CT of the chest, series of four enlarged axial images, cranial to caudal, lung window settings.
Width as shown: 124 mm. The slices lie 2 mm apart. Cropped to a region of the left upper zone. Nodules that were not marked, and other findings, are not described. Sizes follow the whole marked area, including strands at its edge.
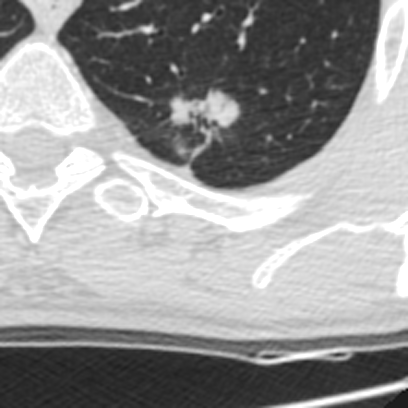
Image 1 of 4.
A solid pulmonary nodule is seen in the left upper lung; it measures about 2.0 x 1.2 cm on this slice.
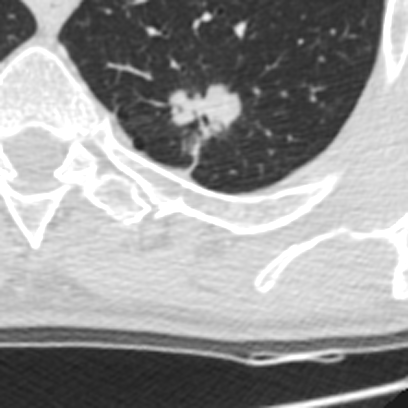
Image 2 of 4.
The pulmonary nodule measures about 2.1 x 1.6 cm here. It is dense throughout, with no ground-glass part.
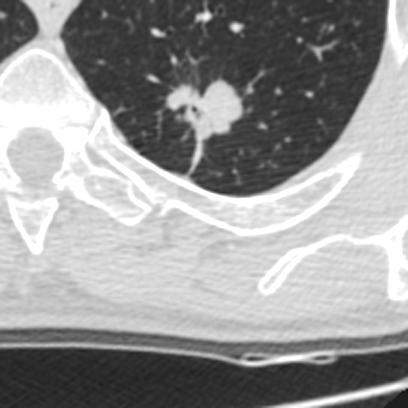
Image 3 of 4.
The pulmonary nodule measures about 2.3 x 2.0 cm here.
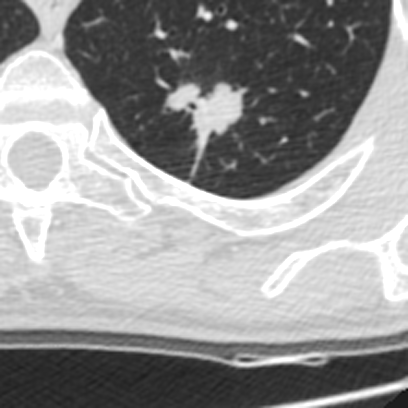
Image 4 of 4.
It measures about 2.3 x 2.0 cm on this slice.
Conclusion: Solid pulmonary nodule in the left upper lung, up to 2.3 cm on these images.